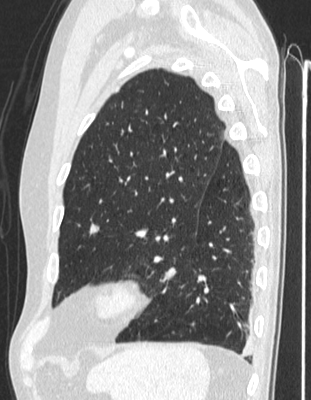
CT of the lungs, sagittal reformatted image, lung window settings.
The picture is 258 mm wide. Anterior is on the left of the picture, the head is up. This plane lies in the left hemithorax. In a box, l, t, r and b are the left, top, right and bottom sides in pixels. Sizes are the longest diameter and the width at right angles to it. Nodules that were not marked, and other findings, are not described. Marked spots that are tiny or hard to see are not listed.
This plane shows a solid nodule of about 18 x 8 mm in the left lower lobe, posterior. It is of uniform soft-tissue density and hides the vessels within it. Its bounding box is l=243, t=335, r=252, b=356.